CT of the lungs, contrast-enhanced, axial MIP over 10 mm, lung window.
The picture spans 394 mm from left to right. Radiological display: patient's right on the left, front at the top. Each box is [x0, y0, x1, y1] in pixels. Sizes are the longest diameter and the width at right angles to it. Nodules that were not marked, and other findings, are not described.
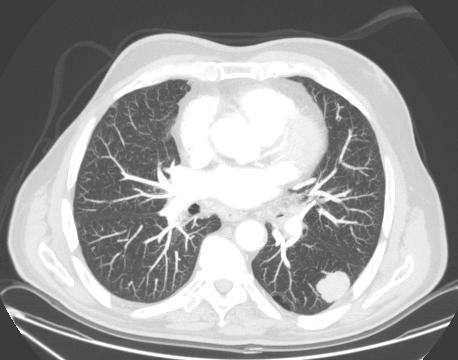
FINDINGS: There is a solid mass in the left lung, posterior, measuring about 30 by 26 mm. Location on the image: [316, 272, 350, 303].
Summary: Left lung: solid mass, 30 mm.